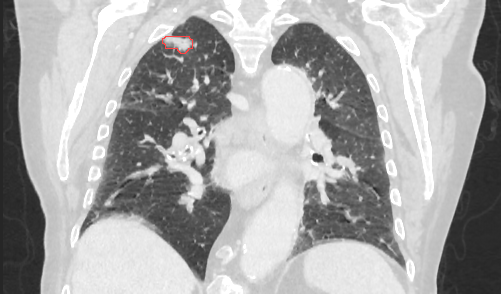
Chest CT with intravenous contrast, coronal reformatted image, lung window settings.
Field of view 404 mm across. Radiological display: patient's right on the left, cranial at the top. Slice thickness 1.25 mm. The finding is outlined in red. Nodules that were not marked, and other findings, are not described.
FINDINGS: A solid nodule is seen in the right upper lobe; it measures about 24 x 14 mm on this plane.